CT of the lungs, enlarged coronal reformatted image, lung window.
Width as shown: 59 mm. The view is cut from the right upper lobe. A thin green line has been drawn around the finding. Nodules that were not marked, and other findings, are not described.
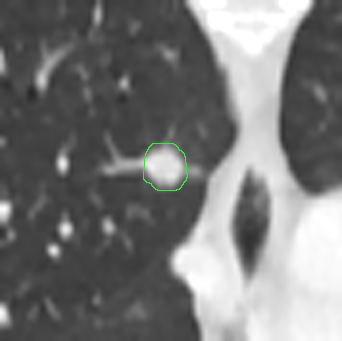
FINDINGS: Solid pulmonary nodule in the right upper lobe, about 0.8 x 0.8 cm.
Summary: Solid pulmonary nodule in the right upper lobe, 0.8 cm.